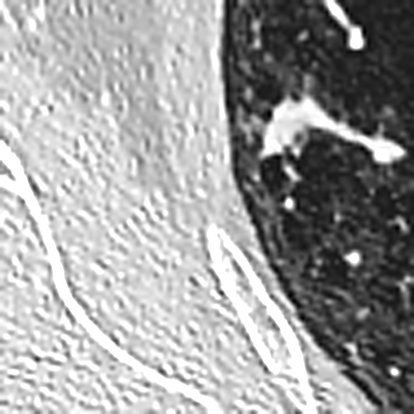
CT of the chest, magnified axial image, lung window settings.
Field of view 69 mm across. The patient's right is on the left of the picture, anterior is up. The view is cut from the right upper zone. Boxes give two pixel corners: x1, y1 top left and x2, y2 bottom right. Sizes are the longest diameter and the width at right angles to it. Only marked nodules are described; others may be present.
Description: Solid lung nodule in the upper zone of the right lung, peripheral, about 9 x 6 mm. It is of uniform soft-tissue density and hides the vessels within it. Its bounding box is x1=273 y1=106 x2=312 y2=157.